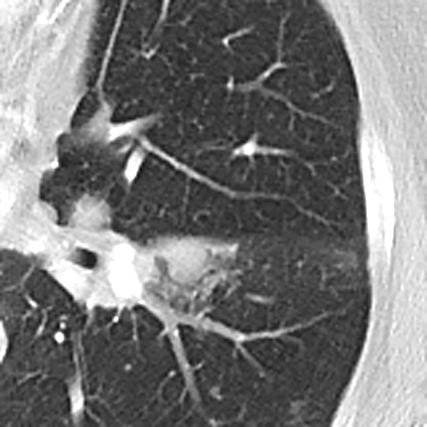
CT of the lungs, axial slice, magnified, lung window (level -500, width 1500 HU).
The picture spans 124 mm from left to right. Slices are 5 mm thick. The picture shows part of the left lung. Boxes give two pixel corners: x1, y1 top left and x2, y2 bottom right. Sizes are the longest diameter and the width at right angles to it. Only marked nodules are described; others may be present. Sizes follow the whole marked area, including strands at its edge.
FINDINGS: At least two lesions are seen on this slice. (1) 12 x 9 mm pulmonary nodule in the left lung, against the mediastinum or hilum, within x1=89 y1=278 x2=130 y2=311. (2) Group of merging nodules or irregular mass, 32 x 13 mm, in the left lung, within x1=131 y1=241 x2=237 y2=287.
Summary: Multiple pulmonary lesions, up to 32 mm here.